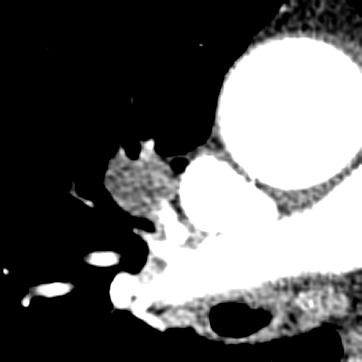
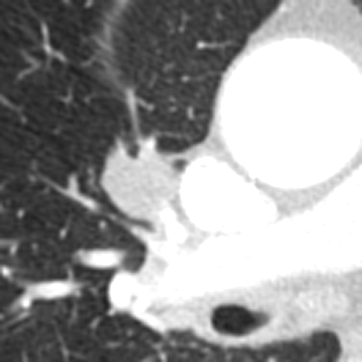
Chest CT, enlarged axial image, shown in a soft-tissue window and a lung window.
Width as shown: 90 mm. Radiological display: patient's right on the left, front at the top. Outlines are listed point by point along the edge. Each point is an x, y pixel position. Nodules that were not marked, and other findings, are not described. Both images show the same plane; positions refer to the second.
{"findings": "This slice shows a solid nodule of about 1.9 x 1.7 cm in the lung, abutting the mediastinal or hilar structures.", "appearance": "It is dense throughout, with no ground-glass part. It is of soft-tissue attenuation, about 40 HU.", "position": "Its edge follows 113,151 104,163 104,184 124,215 149,218 155,212 156,203 162,197 169,198 176,189 176,172 155,154 139,162.", "impression": "1.9 cm solid nodule in the lung."}